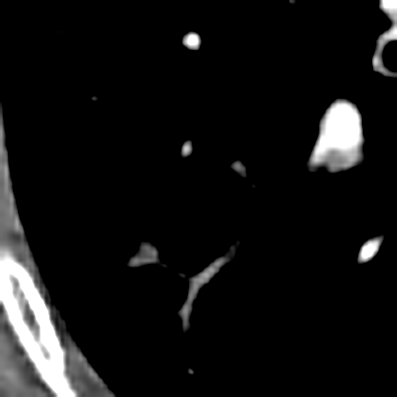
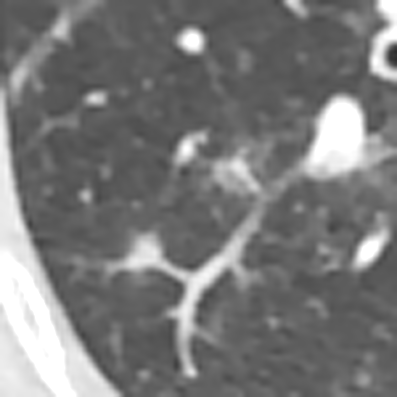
Thoracic CT, enlarged transverse slice, shown in a soft-tissue window and a lung window.
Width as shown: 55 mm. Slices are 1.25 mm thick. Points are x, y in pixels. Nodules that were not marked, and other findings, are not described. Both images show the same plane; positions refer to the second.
On this image: Two nodules are seen on this slice. (1) Nodule, 5 mm, at (148, 255). (2) 5 mm nodule, away from the chest wall, at (238, 182).
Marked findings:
Two pulmonary nodules, the largest 5 mm on this slice.